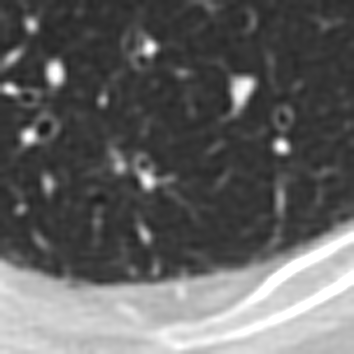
Chest CT, three magnified axial slices from top to bottom, lung window (level -450, width 1500 HU).
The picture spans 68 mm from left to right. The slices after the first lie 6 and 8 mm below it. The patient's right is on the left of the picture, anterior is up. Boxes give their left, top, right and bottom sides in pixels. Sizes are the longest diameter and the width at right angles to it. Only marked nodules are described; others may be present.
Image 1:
A solid nodule is seen in the lung; it measures about 0.5 x 0.3 cm on this slice. It is larger on the slices below. It lies within left=112, top=154, right=125, bottom=176.
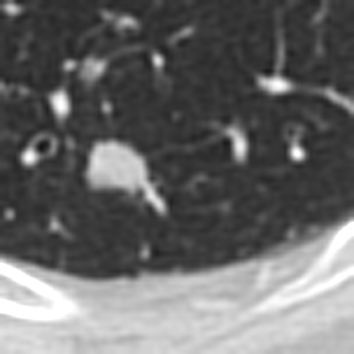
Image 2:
This slice shows two pulmonary nodules. (1) Nodule, 0.6 x 0.5 cm, surrounded by aerated lung, within left=79, top=56, right=106, bottom=87. (2) Solid nodule, 1.2 x 0.9 cm, surrounded by aerated lung, within left=89, top=140, right=148, bottom=190.
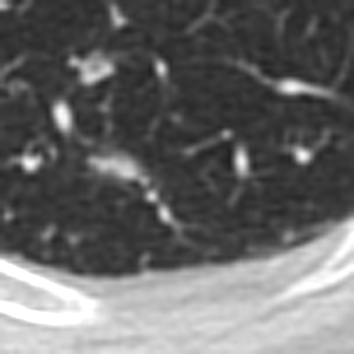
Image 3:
This slice shows two pulmonary nodules. (1) Nodule, 0.7 x 0.6 cm, surrounded by aerated lung, within left=84, top=51, right=115, bottom=86. (2) 1.0 x 0.6 cm solid nodule, within left=89, top=149, right=139, bottom=181.
Conclusion: These slices show multiple nodules.